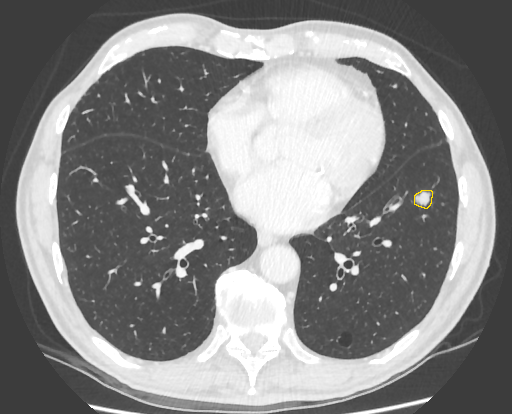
Chest CT, contrast-enhanced, axial image, lung window settings.
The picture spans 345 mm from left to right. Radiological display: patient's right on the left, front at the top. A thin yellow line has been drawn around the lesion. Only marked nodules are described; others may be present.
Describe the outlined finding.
This slice shows a solid nodule of about 14 by 11 mm in the left lower lung.